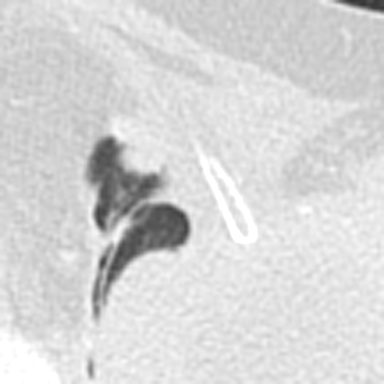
CT of the lungs, series of six magnified axial images, cranial to caudal, lung window settings.
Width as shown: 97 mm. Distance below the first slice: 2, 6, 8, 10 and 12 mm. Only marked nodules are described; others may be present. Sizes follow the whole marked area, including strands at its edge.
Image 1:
Solid nodule in the lung, about 1.9 x 0.9 cm. It is larger on the slices below.
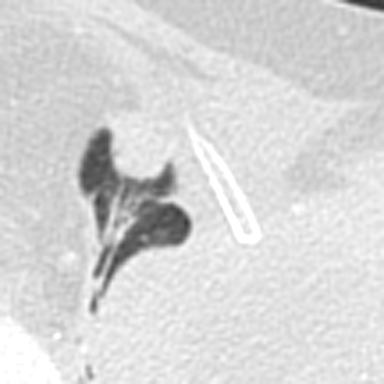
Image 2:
About 2.1 x 1.8 cm here.
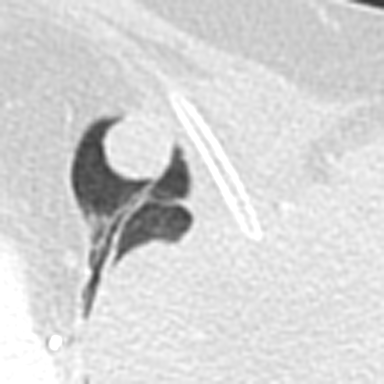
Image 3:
About 1.9 x 1.6 cm here.
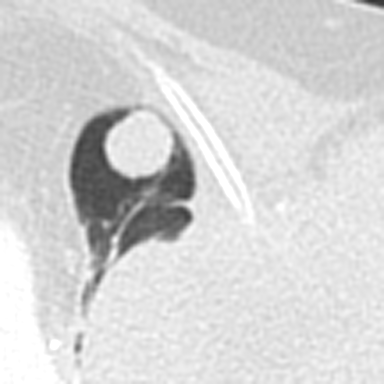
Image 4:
At this level it is about 1.7 x 1.5 cm. It is of uniform soft-tissue density and hides the vessels within it.
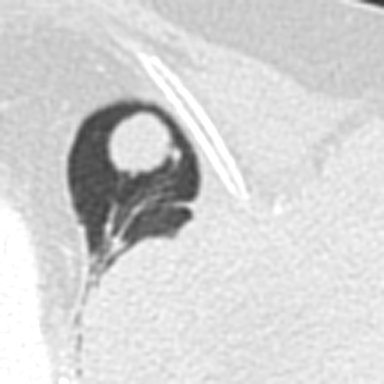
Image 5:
At this level it is about 1.5 x 1.4 cm.
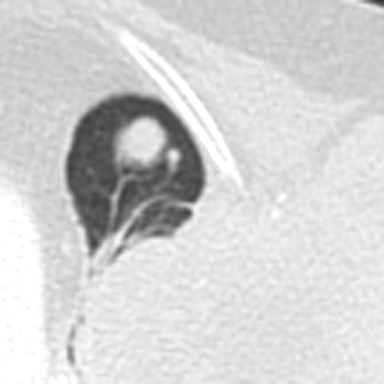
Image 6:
It measures about 1.0 x 0.9 cm on this slice. It is larger on the slices above.
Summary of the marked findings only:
Solid nodule in the lung. It measures 2.1 x 1.8 cm on its widest slice and 15 mm from top to bottom, volume about 2.3 mL.